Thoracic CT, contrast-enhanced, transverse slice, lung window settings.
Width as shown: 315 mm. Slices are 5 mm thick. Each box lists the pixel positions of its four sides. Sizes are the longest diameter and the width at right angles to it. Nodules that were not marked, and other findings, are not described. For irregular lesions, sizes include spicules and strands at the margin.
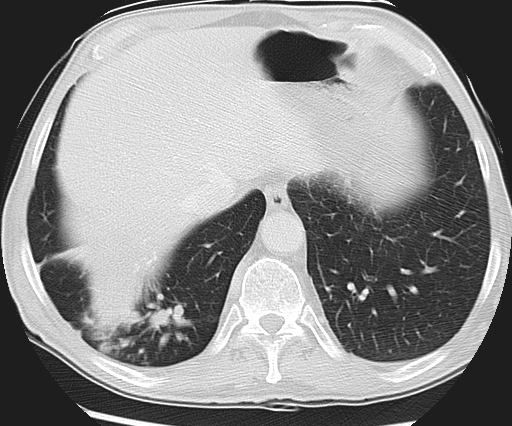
A lesion is seen in the right lower zone, posteriorly; it measures about 45 x 27 mm on this slice. Its bounding box is left=123, top=305, right=195, bottom=350.